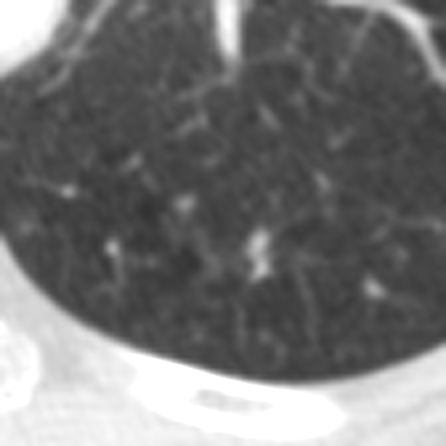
Thoracic CT, magnified axial slice, lung window (level -550, width 1400 HU).
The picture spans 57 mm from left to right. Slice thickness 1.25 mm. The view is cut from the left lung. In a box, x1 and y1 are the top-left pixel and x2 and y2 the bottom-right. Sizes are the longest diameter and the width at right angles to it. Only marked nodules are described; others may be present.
- Findings: Nodule in the left lung, about 0.7 x 0.4 cm.
- Position: Its bounding box is x1=250 y1=234 x2=275 y2=283.